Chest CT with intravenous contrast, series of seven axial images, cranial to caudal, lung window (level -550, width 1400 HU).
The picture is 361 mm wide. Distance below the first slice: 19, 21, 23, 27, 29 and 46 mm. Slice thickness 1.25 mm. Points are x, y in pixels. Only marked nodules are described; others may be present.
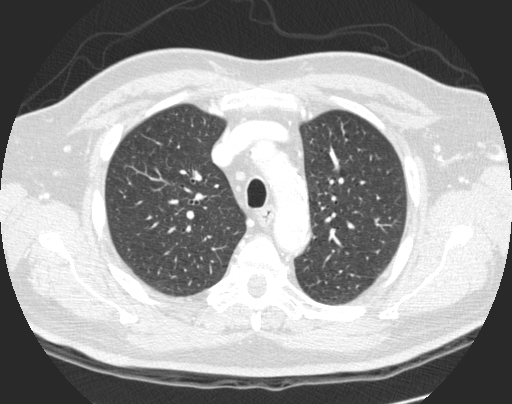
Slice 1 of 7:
No nodule is marked on this slice.
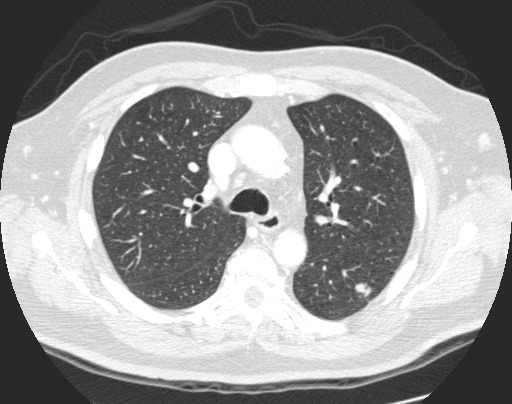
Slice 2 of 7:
This slice shows a solid nodule of about 12 by 8 mm in the left lung, posterior. This slice passes near its upper edge. Location on the image: (362, 288).
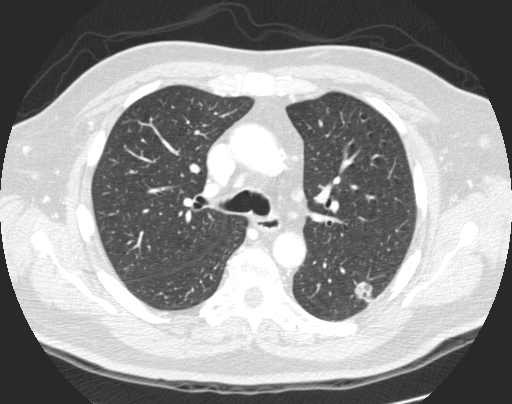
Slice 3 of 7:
It measures about 15 by 13 mm on this slice. It is of uniform soft-tissue density and hides the vessels within it. It lies at (364, 291).
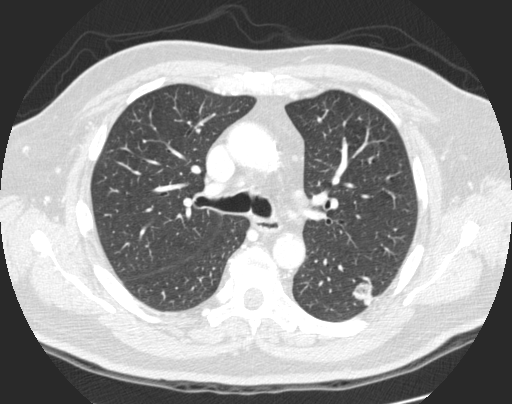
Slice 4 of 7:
About 17 by 16 mm here. It is largest on this slice. It lies at (363, 293).
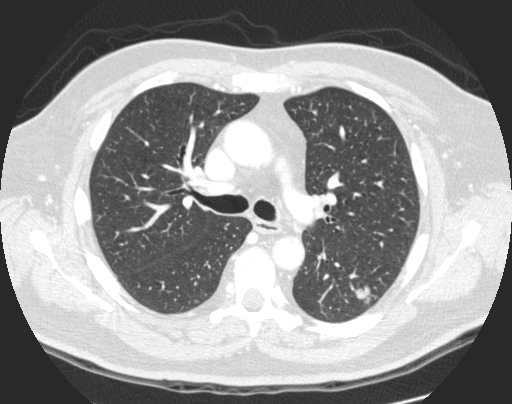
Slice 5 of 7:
The nodule measures about 13 by 11 mm here. Position: (364, 295).
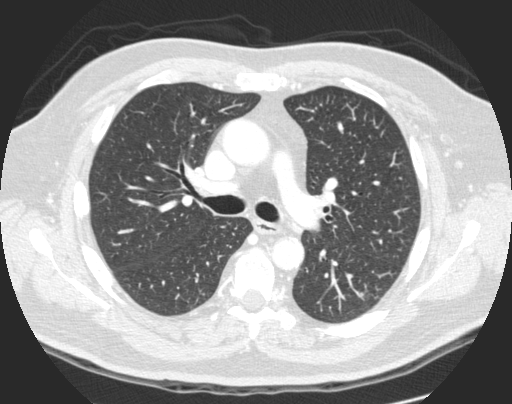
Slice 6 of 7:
About 6 by 4 mm here. This slice passes near its lower edge. Location on the image: (361, 295).
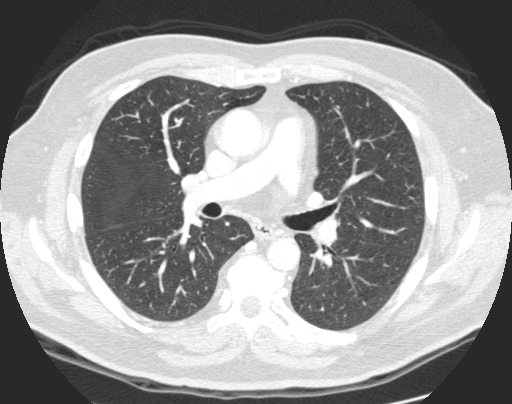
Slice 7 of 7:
No marked nodule on this slice.
Impression: Solid nodule in the left lung. It has a volume of about 1.4 mL and a craniocaudal extent of 13 mm.